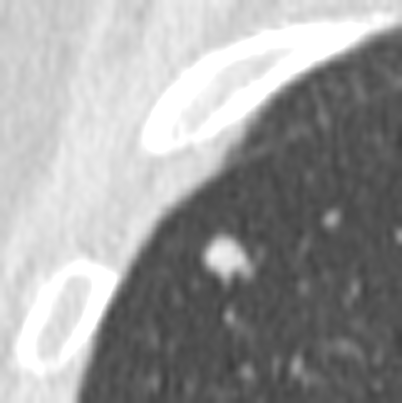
CT of the lungs, magnified sagittal reformatted image, lung window (level -600, width 1600 HU).
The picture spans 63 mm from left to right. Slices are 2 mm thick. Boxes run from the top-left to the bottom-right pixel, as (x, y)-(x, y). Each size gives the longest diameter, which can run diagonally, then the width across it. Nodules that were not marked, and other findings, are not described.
- Findings: This plane shows a nodule of about 6 x 4 mm in the lung.
- Position: Its bounding box is (212, 237)-(239, 272).